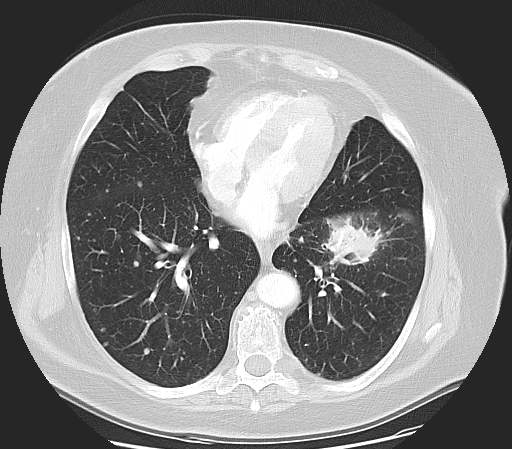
CT of the lungs with intravenous contrast, series of seven axial images, cranial to caudal, lung window settings.
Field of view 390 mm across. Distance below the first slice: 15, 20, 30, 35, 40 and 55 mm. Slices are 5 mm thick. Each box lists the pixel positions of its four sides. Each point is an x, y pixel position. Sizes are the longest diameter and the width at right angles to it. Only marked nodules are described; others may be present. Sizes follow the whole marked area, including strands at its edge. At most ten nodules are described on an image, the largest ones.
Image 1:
At least 12 lesions are seen on this slice. (1) 3 mm nodule in the right lower zone, subpleural, at (78, 239). (2) 3 mm nodule in the lower zone of the right lung, away from the chest wall, at (89, 214). (3) 4 mm nodule in the lower zone of the right lung, posterior, close to the pleura, at (96, 309). (4) Nodule, 4 mm, in the right lower lung, posterior, close to the pleura, at (102, 331). (5) Nodule, 4 mm, in the right lower lung, posterior, against the costal pleura, at (105, 344). (6) Nodule, 3 mm, in the lower zone of the right lung, surrounded by aerated lung, at (107, 191). (7) Nodule, 5 mm, in the right lower zone, surrounded by aerated lung, at (136, 263). (8) 6 x 4 mm nodule in the right lower lung, away from the chest wall, at (140, 183). (9) Nodule, 6 mm, in the right lower lung, posterior, surrounded by aerated lung, within left=144, top=349, right=150, bottom=355. (10) Group of merging nodules or irregular mass, 47 x 36 mm, in the left lung, within left=321, top=218, right=381, bottom=264.
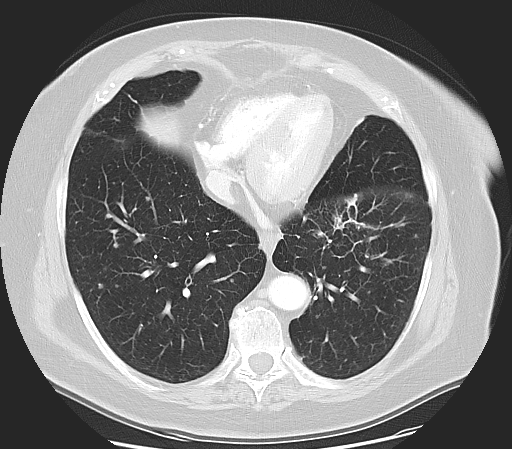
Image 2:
Three nodules are seen on this slice. (1) Nodule, 5 mm, in the right lower zone, at (100, 287). (2) Nodule, 4 mm, in the right lower zone, away from the chest wall, at (116, 285). (3) Nodule, 4 mm, in the lower zone of the right lung, surrounded by aerated lung, at (232, 281).
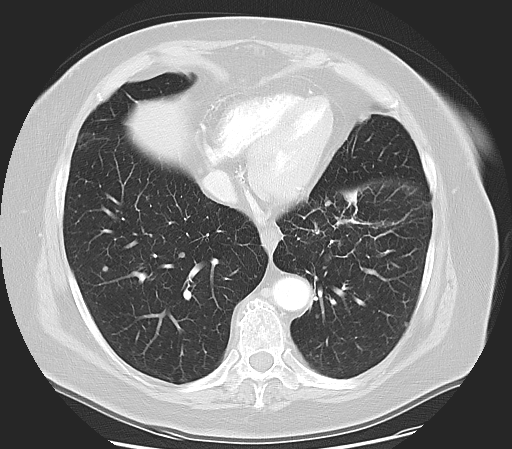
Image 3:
There are three pulmonary nodules on this slice. (1) 5 mm nodule in the lower zone of the right lung, surrounded by aerated lung, at (105, 269). (2) Nodule, 5 mm, in the right lower lung, away from the chest wall, within left=179, top=252, right=185, bottom=257. (3) 4 mm nodule in the lower zone of the left lung, surrounded by aerated lung, at (329, 203).
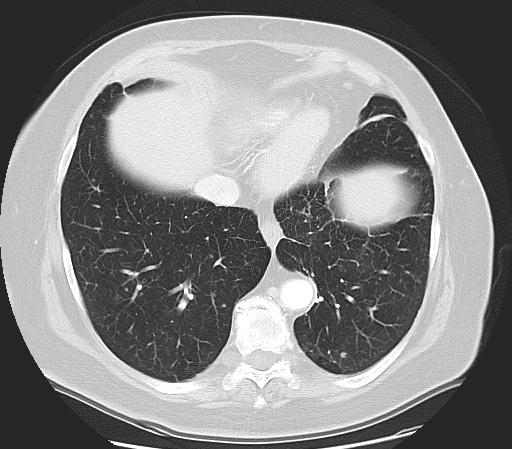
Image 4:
There are two pulmonary nodules on this slice. (1) Nodule, 3 mm, in the right lower zone, surrounded by aerated lung, at (93, 180). (2) Nodule, 6 mm, in the left lower lung, posteriorly, within left=341, top=352, right=347, bottom=358.
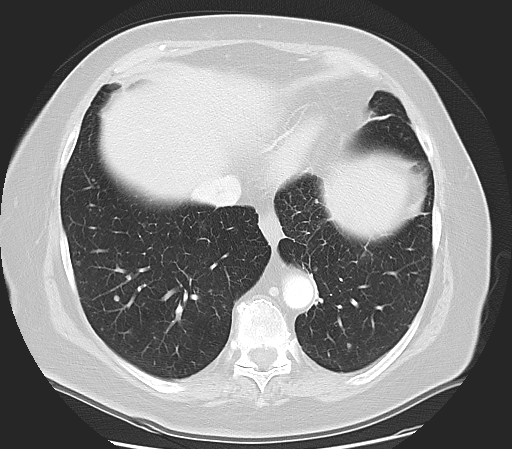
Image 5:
Seven nodules are seen on this slice. (1) 4 mm nodule in the lower zone of the right lung, at (78, 263). (2) 3 mm nodule in the right lower zone, away from the chest wall, at (93, 180). (3) Nodule, 3 mm, in the lower zone of the right lung, away from the chest wall, at (98, 187). (4) 3 mm nodule in the lower zone of the right lung, posterior, subpleural, at (102, 329). (5) Nodule, 4 mm, in the right lower zone, posteriorly, surrounded by aerated lung, at (117, 299). (6) Nodule, 4 mm, in the left basal zone, at (316, 201). (7) Nodule, 5 mm, in the left basal zone, posteriorly, surrounded by aerated lung, at (349, 345).
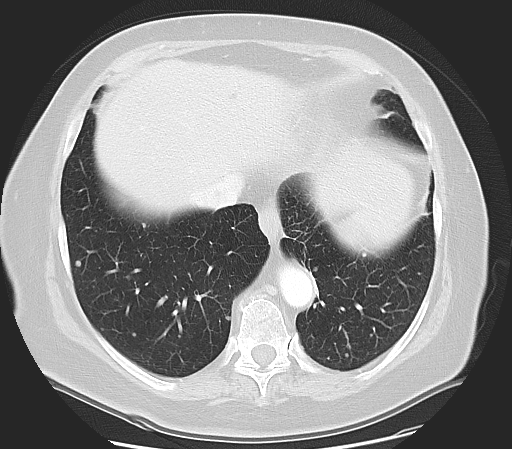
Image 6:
There are nine pulmonary nodules on this slice. (1) Nodule, 5 mm, in the right lower zone, close to the pleura, at (78, 264). (2) 4 x 2 mm nodule in the right lower lung, posteriorly, close to the pleura, at (102, 329). (3) 4 mm nodule in the right lower lung, posterior, surrounded by aerated lung, at (134, 334). (4) Nodule, 4 mm, in the right lower lung, at (144, 225). (5) Nodule, 3 mm, in the right lower zone, posteriorly, away from the chest wall, at (179, 336). (6) 5 x 3 mm nodule in the lower zone of the right lung, posterior, at (227, 318). (7) 5 mm nodule in the basal zone of the left lung, at (315, 269). (8) Nodule, 4 mm, in the basal zone of the left lung, posteriorly, close to the pleura, at (347, 355). (9) Nodule, 3 mm, in the left basal lung, posteriorly, at (371, 336).
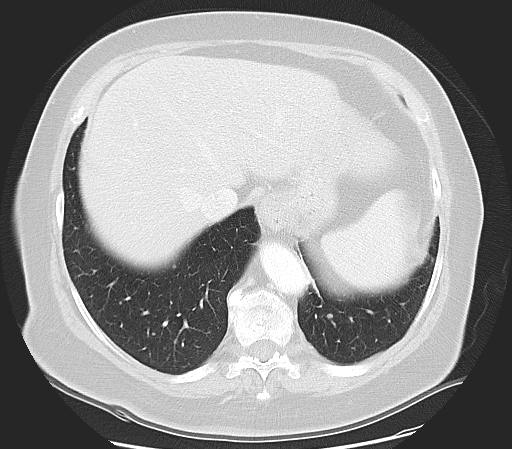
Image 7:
Two nodules are seen on this slice. (1) Nodule, 4 mm, in the basal zone of the right lung, at (174, 267). (2) Nodule, 5 mm, in the left basal lung, away from the chest wall, at (330, 316).
IMPRESSION: Multiple pulmonary lesions in both lungs.